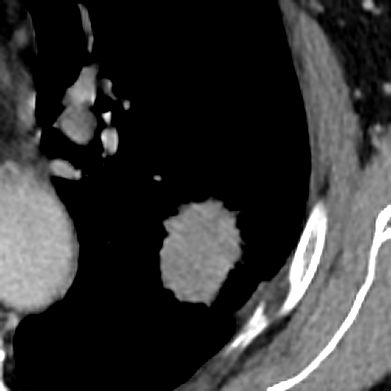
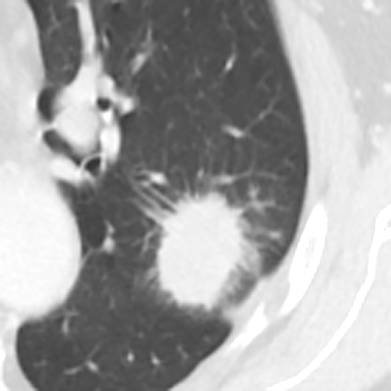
Thoracic CT, magnified axial slice, shown in a soft-tissue window and a lung window.
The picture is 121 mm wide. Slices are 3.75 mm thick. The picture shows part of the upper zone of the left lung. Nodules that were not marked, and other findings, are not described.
A solid mass is seen in the upper zone of the left lung, peripheral; it measures about 3.4 x 2.6 cm on this slice. It is of uniform soft-tissue density and hides the vessels within it. It is of soft-tissue attenuation, about 60 HU. Distance to the pleura is about 6 mm.